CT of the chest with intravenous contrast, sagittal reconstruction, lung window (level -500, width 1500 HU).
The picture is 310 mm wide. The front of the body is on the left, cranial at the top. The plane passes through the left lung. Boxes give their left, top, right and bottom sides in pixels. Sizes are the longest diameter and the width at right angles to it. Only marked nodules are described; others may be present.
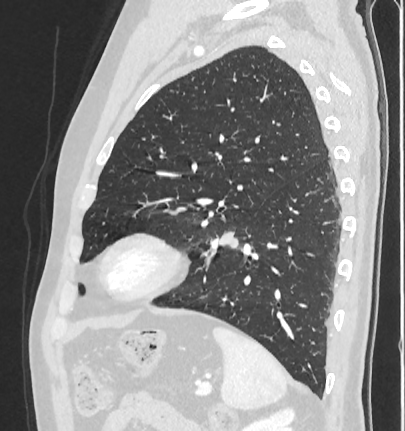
Findings: Solid lung nodule in the left lung, about 1.6 x 1.4 cm. It is dense throughout, with no ground-glass part. Position: left=220, top=232, right=238, bottom=247.
Conclusion: 1.6 cm solid lung nodule in the left lung.